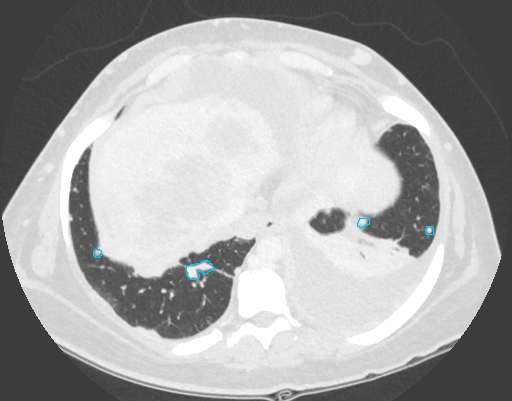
Chest CT with intravenous contrast, axial image, lung window settings.
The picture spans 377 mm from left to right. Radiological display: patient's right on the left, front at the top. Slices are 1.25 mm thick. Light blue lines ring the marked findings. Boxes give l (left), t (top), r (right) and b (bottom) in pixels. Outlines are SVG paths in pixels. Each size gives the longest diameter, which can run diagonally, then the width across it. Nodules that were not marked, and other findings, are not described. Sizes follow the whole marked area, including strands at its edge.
- Findings: This slice shows at least four nodules. (1) 5 mm pulmonary nodule in the lower zone of the right lung, within l=94, t=250, r=100, b=256. (2) Irregular nodule or cluster of touching nodules, 20 by 11 mm, in the right lower zone, outline M212 267L208 262L204 261L200 264L188 266L187 274L191 278H197L198 269L206 272Z. (3) 9 by 6 mm pulmonary nodule in the left lower zone, posterior, within l=358, t=219, r=368, b=226. (4) Pulmonary nodule, 6 mm, in the left lower lung, posteriorly, within l=426, t=227, r=432, b=233.
- Impression: Multiple pulmonary nodules in both lungs, up to 20 mm here.